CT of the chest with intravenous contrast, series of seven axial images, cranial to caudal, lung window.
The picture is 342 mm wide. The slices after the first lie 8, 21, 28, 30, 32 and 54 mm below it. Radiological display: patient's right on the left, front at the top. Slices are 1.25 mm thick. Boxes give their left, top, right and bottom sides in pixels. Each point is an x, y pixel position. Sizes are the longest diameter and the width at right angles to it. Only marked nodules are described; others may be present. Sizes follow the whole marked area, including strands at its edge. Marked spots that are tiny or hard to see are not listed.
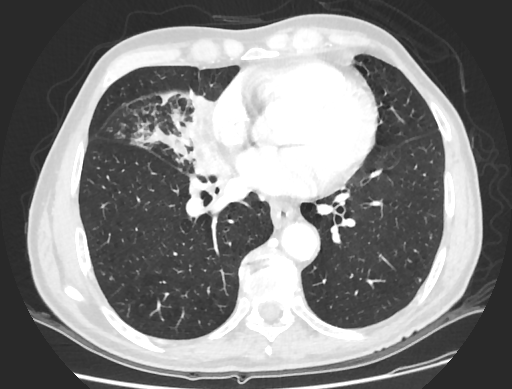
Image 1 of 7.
This slice shows a group of merging nodules or irregular mass of about 6.2 x 5.0 cm in the right lung, anteriorly. It lies within left=149, top=95, right=234, bottom=179.
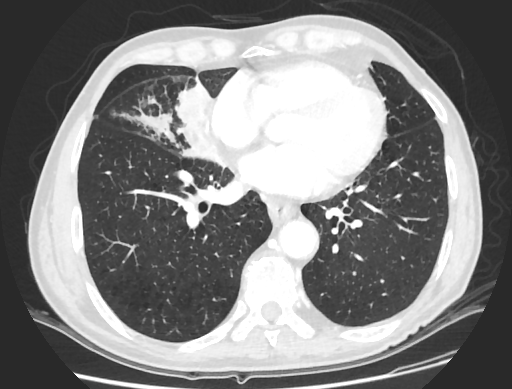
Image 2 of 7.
At least three lesions are seen on this slice. (1) Nodule, 0.4 x 0.3 cm, in the right lower lung, anterior, surrounded by aerated lung, at (153, 101). (2) 2.7 x 1.5 cm cluster of touching nodules or irregular nodule in the right lung, anteriorly, within left=142, top=116, right=174, bottom=139. (3) Irregular mass or group of merging nodules, 5.9 x 3.0 cm, in the right lung, anteriorly, within left=179, top=82, right=225, bottom=165.
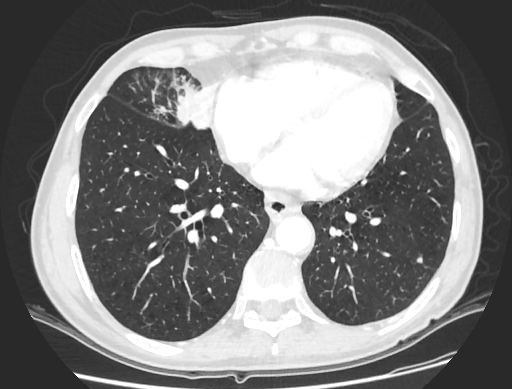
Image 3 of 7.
This slice shows two pulmonary lesions. (1) 3.5 x 2.6 cm solid lesion in the right lung, anteriorly, within left=179, top=83, right=217, bottom=127. (2) Nodule, 0.3 x 0.2 cm, in the left lower zone, posteriorly, at (420, 260).
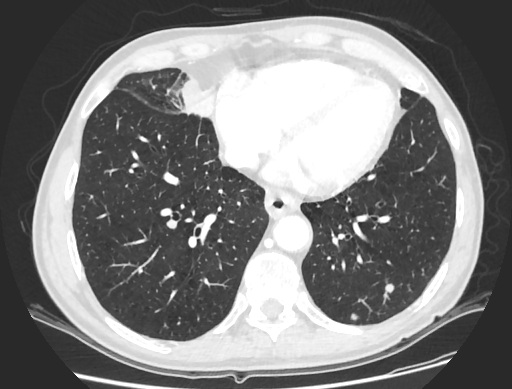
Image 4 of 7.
There are three pulmonary nodules on this slice. (1) Solid lesion, 2.8 x 2.2 cm, in the right lung, anteriorly, within left=183, top=78, right=214, bottom=115. (2) 0.4 x 0.4 cm nodule in the left lower lobe, posterior, at (354, 317). (3) 0.6 x 0.5 cm solid nodule in the left lower lobe, posteriorly, within left=386, top=285, right=394, bottom=292.
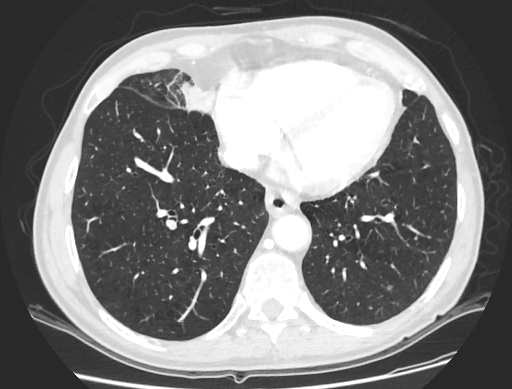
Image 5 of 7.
Two nodules are seen on this slice. (1) 2.5 x 2.3 cm solid lesion in the right lung, anterior, within left=182, top=82, right=214, bottom=112. (2) 0.3 x 0.2 cm solid nodule in the left lower lobe, posteriorly, at (390, 288).
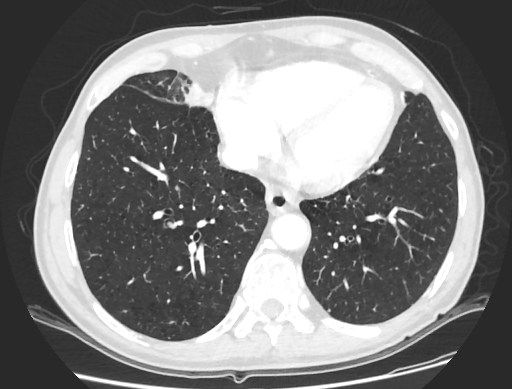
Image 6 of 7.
This slice shows a solid lesion of about 1.9 x 1.7 cm in the right lung, anterior. It is larger on the slices above. Position: left=186, top=84, right=212, bottom=106.
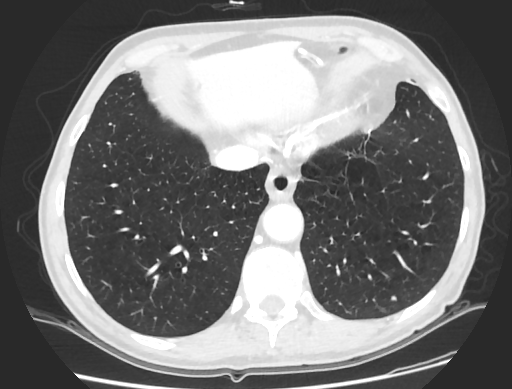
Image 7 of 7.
This slice shows a nodule of about 0.4 x 0.3 cm in the left lower zone, posterior, close to the pleura. It lies about 7 mm from the chest wall pleura. Location on the image: (394, 298).
IMPRESSION: Multiple pulmonary lesions in both lungs.